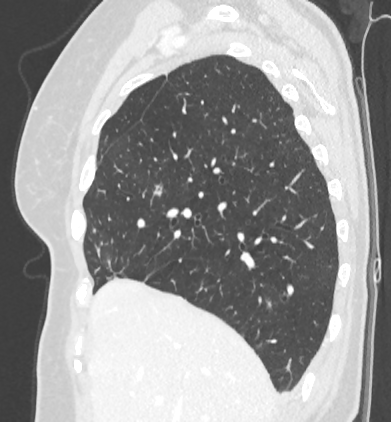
Thoracic CT with intravenous contrast, sagittal reformat, lung window (level -600, width 1600 HU).
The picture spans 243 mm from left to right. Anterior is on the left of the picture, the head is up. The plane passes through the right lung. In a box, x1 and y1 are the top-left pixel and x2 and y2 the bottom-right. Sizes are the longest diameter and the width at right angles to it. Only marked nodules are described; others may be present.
Findings: A pulmonary nodule is seen in the right mid zone; it measures about 5 mm on this plane. Its bounding box is x1=156 y1=187 x2=162 y2=194.
Conclusion: Pulmonary nodule in the right mid lung, mean diameter 5 mm.